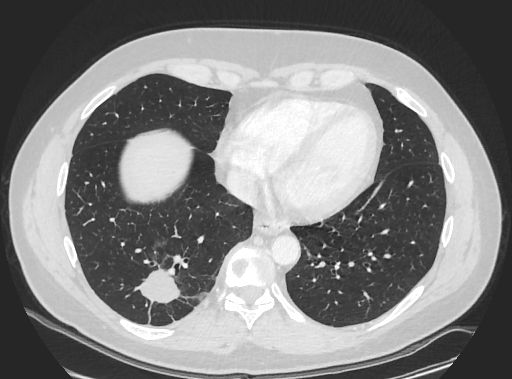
CT of the lungs, contrast-enhanced, axial slice, lung window (level -500, width 1500 HU).
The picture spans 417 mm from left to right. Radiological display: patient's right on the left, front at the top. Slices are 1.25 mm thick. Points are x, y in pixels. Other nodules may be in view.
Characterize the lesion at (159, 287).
Solid mass in the basal zone of the right lung, posteriorly, about 3.4 x 2.9 cm.